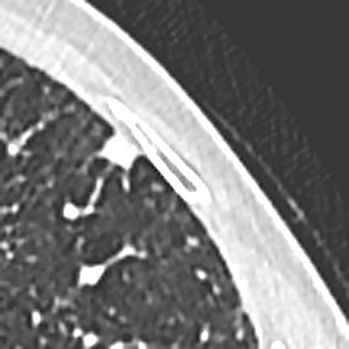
CT of the lungs, magnified transverse slice, lung window (level -600, width 1500 HU).
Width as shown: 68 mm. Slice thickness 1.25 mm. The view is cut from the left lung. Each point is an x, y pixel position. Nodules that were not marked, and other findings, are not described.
There is a solid lung nodule in the left lung, against the costal pleura, measuring about 8 by 6 mm. Position: (123, 153).